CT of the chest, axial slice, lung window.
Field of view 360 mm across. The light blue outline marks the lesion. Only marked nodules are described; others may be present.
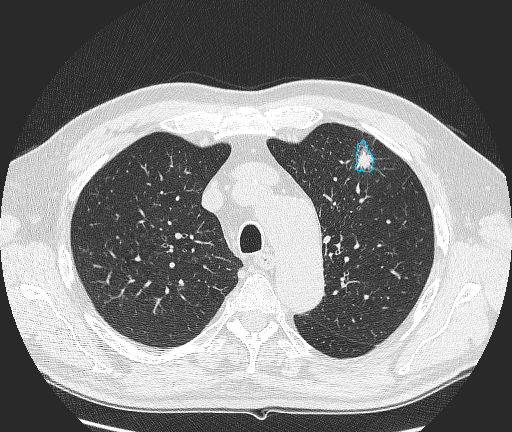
On this image: This slice shows a solid pulmonary nodule of about 2.1 x 1.3 cm in the left upper lung, anteriorly.